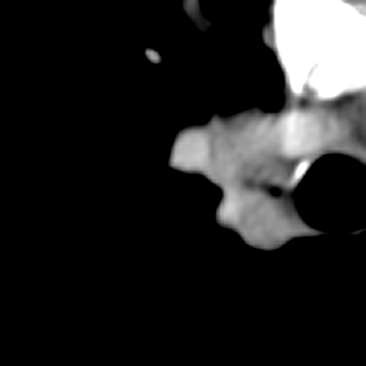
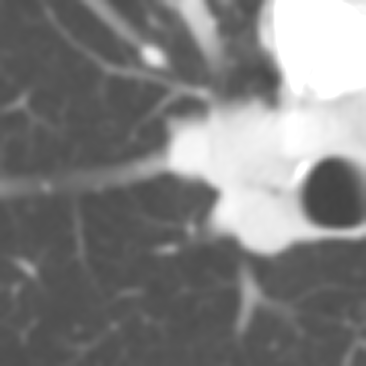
Thoracic CT, axial image, magnified, mediastinal window, then lung window.
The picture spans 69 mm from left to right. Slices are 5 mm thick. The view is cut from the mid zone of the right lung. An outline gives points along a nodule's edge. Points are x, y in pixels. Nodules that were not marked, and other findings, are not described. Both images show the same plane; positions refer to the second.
On this image: There is a solid lesion in the right mid zone, measuring about 1.3 x 1.1 cm. It is dense throughout, with no ground-glass part. On the soft-tissue window it remains visible, about 10 HU. Outline: 250,193 239,203 235,232 257,258 272,258 295,239 291,208 271,193.
Impression: Mid zone of the right lung: solid lesion, 1.3 cm.